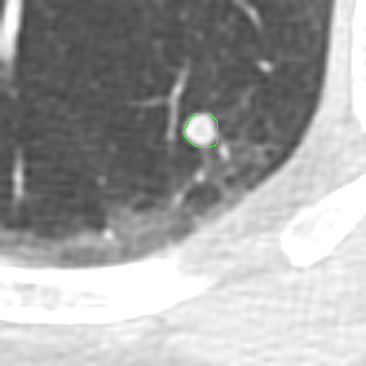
Chest CT, enlarged transverse slice, lung window (level -600, width 1500 HU).
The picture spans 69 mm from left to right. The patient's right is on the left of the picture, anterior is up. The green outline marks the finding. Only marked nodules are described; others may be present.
On this image: Solid nodule in the lung, away from the chest wall, about 6 mm. It is dense throughout, with no ground-glass part.
IMPRESSION: Solid nodule in the lung, 6 mm.